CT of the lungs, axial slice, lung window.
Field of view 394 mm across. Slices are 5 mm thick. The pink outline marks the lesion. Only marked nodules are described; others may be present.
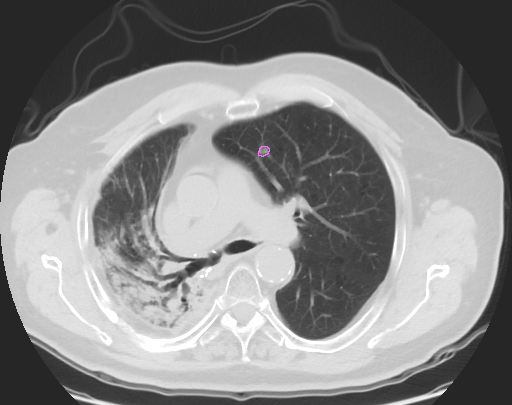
Description: This slice shows an oval nodule of about 8 by 6 mm in the left lung, anteriorly, away from the chest wall.
Impression: Left lung: nodule, mean diameter 7 mm.